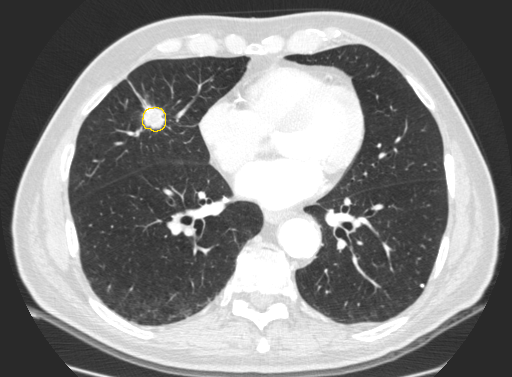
Chest CT, axial slice, lung window.
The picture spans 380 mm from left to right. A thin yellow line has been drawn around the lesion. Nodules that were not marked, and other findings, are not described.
{"findings": "A solid lung nodule is seen in the right lung, anteriorly, surrounded by aerated lung; it measures about 1.7 x 1.7 cm on this slice.", "appearance": "It is dense throughout, with no ground-glass part."}